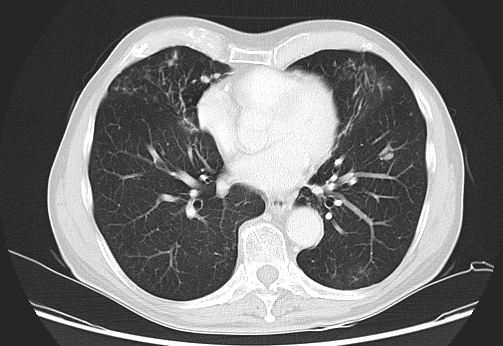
Thoracic CT, axial image, lung window (level -500, width 1500 HU).
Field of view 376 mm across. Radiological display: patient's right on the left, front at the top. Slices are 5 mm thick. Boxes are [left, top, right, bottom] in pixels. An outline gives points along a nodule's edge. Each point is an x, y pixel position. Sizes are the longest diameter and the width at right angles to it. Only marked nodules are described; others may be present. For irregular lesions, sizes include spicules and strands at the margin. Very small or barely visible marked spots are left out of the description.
Description: This slice shows at least eight nodules. (1) 0.3 x 0.2 cm pulmonary nodule in the right lung, anterior, peripheral, at (115, 88). (2) Pulmonary nodule, 0.3 x 0.2 cm, in the right lung, anterior, at (124, 89). (3) 0.4 x 0.2 cm pulmonary nodule in the right lower lung, anterior, at (133, 89). (4) Pulmonary nodule, 0.4 x 0.2 cm, in the right lung, anterior, at (164, 82). (5) Cluster of touching nodules or irregular nodule, 1.4 x 0.8 cm, in the right lung, anteriorly, within [167, 51, 177, 67]. (6) 1.6 x 0.6 cm cluster of touching nodules or irregular nodule, anterior, outline 221,74 214,73 211,74 209,78 202,76 201,79 204,83 213,80 211,79 214,76 216,79. (7) 1.2 x 0.4 cm irregular nodule or cluster of touching nodules in the left lung, anteriorly, within [358, 63, 374, 69]. (8) 1.0 x 0.5 cm pulmonary nodule in the left lung, surrounded by aerated lung, within [381, 154, 394, 160].
Impression: Multiple pulmonary nodules in both lungs, up to 1.6 cm here.